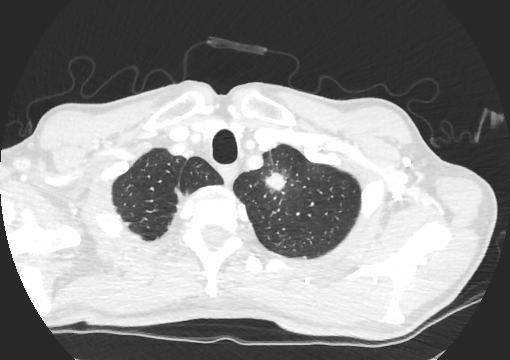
Chest CT with intravenous contrast, axial slice, lung window settings.
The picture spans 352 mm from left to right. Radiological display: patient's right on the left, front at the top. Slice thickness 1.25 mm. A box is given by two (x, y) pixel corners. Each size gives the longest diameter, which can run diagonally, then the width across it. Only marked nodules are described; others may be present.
{"findings": "A solid lung nodule is seen in the left upper lobe; it measures about 14 x 13 mm on this slice.", "position": "Its bounding box is (266, 173)-(286, 190)."}